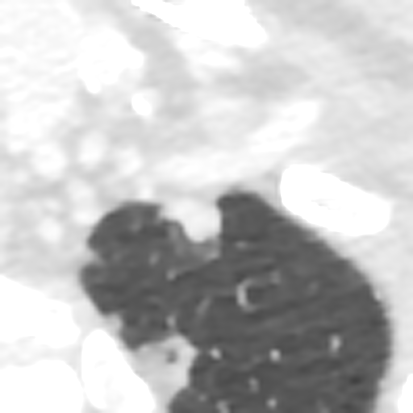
Chest CT, magnified transverse slice, lung window settings.
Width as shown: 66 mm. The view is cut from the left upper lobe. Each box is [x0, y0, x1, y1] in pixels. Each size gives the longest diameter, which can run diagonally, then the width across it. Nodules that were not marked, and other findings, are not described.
FINDINGS: This slice shows two pulmonary nodules. (1) 9 by 7 mm lung nodule in the left lung, against the mediastinum or hilum, within [146, 342, 191, 395]. (2) 9 by 7 mm solid lung nodule in the left upper lobe, within [171, 196, 220, 241].
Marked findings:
Multiple pulmonary nodules, up to 9 mm here.